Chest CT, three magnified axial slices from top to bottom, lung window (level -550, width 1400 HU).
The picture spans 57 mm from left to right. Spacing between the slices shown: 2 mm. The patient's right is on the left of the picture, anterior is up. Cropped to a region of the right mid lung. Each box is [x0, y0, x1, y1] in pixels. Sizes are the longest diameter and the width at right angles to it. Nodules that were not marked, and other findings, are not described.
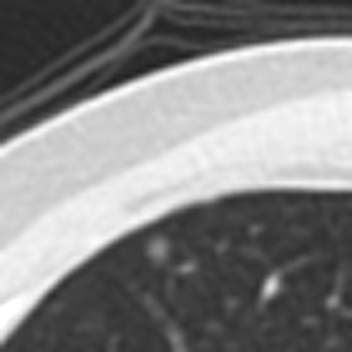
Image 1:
There is a nodule in the mid zone of the right lung, measuring about 5 mm. Its bounding box is [146, 237, 175, 265].
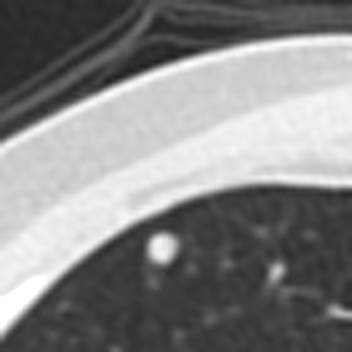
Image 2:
A nodule is seen in the right mid zone, peripheral; it measures about 6 mm on this slice. Location on the image: [146, 231, 180, 266].
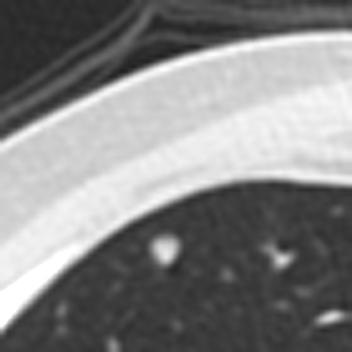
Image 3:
A nodule is seen in the right mid lung, close to the pleura; it measures about 6 mm on this slice. Position: [151, 236, 185, 266].
IMPRESSION: Nodule in the mid zone of the right lung, up to 6 mm on these images.